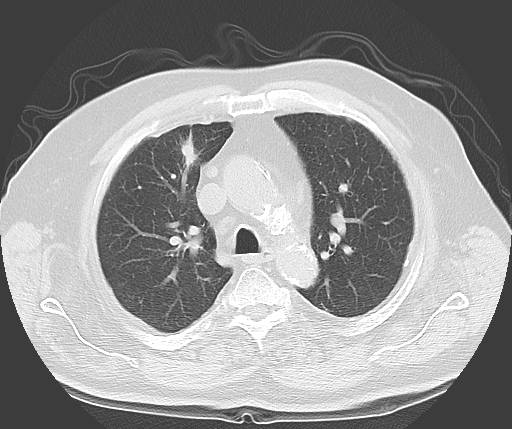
CT of the lungs, axial slice, lung window.
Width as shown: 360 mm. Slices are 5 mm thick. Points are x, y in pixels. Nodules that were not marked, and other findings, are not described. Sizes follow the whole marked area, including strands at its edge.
Description: Solid nodule in the upper zone of the right lung, anterior, about 26 by 11 mm. It is dense throughout, with no ground-glass part. Location on the image: (187, 149).
Impression: Solid nodule in the right upper zone, 26 mm.